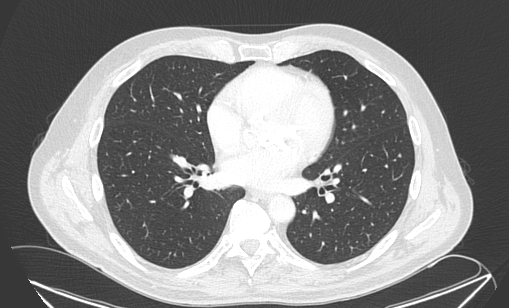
Thoracic CT with intravenous contrast, five axial slices from top to bottom, lung window.
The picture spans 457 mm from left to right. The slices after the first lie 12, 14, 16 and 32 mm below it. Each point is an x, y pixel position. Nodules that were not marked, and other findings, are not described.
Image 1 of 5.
No nodule is recorded at this level.
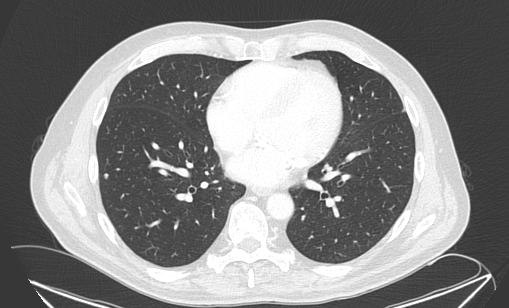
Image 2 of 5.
Nodule in the right lung, subpleural, about 6 mm. It lies at (106, 176).
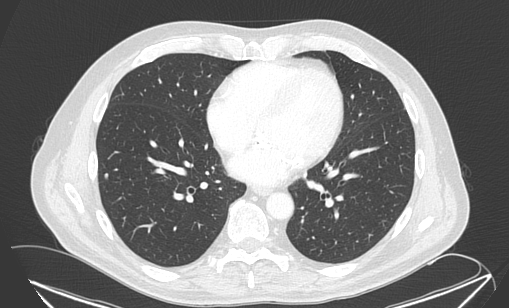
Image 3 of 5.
A nodule is seen in the right lung, peripheral; it measures about 7 mm on this slice. It lies at (106, 176).
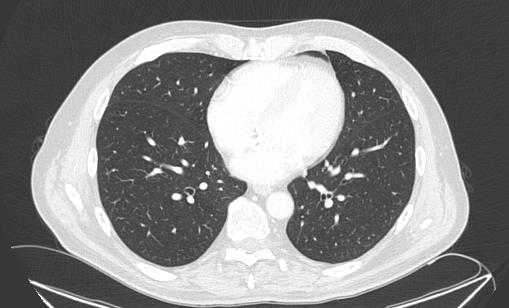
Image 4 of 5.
A nodule is seen in the right lung; it measures about 3 mm on this slice. It is larger on the slices above. Position: (107, 174).
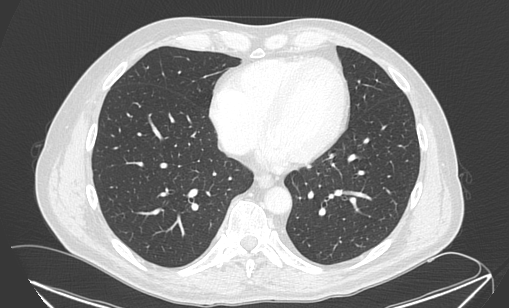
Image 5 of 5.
No marked nodule on this slice.
Impression: Nodule in the right lung. It measures 7 mm on its widest slice and 6 mm from top to bottom, volume about 110 mm³.